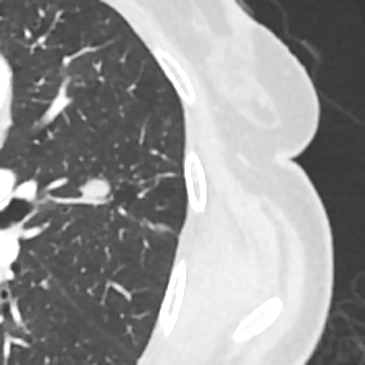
Thoracic CT, series of five enlarged axial images, cranial to caudal, lung window settings.
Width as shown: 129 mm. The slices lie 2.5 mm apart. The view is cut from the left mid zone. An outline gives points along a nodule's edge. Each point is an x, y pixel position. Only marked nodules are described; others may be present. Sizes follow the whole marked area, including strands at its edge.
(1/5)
Solid pulmonary nodule in the left mid zone, about 10 by 6 mm. Its outline runs through (82, 190) (83, 197) (101, 195) (107, 192) (108, 184) (104, 181) (91, 181).
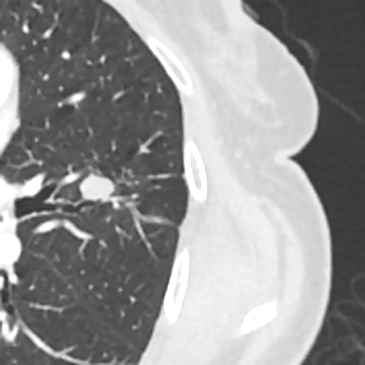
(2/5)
There is a solid pulmonary nodule in the mid zone of the left lung, measuring about 11 by 9 mm. Outline: (82, 190) (85, 199) (108, 199) (112, 195) (112, 184) (101, 177) (94, 177).
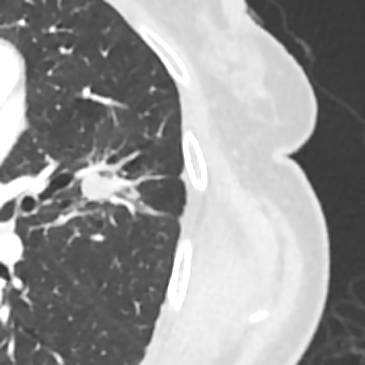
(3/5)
Solid pulmonary nodule in the left mid lung, about 16 by 9 mm. Its outline runs through (82, 184) (89, 199) (108, 197) (127, 186) (125, 182) (116, 181) (107, 175) (90, 175).
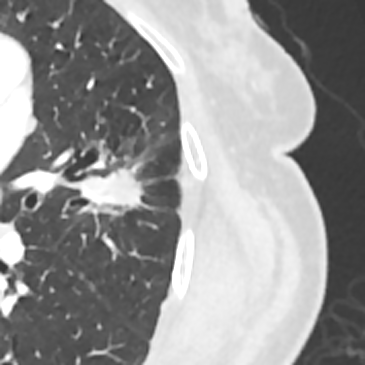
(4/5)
A solid pulmonary nodule is seen in the mid zone of the left lung; it measures about 21 by 14 mm on this slice. Outline: (141, 195) (133, 176) (126, 169) (120, 169) (104, 179) (98, 177) (90, 179) (83, 186) (87, 194) (97, 203) (137, 205) (137, 199).
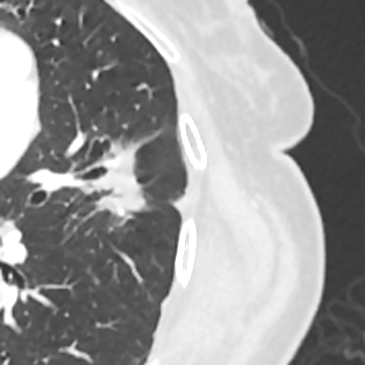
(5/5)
This slice shows a cluster of touching nodules or irregular nodule of about 26 by 19 mm in the mid zone of the left lung. It is dense throughout, with no ground-glass part. Its edge follows (134, 146) (112, 165) (100, 181) (95, 182) (100, 189) (111, 192) (111, 195) (99, 205) (117, 218) (143, 211) (143, 194) (133, 171).
Conclusion: Solid pulmonary nodule in the mid zone of the left lung, up to 26 mm on these images.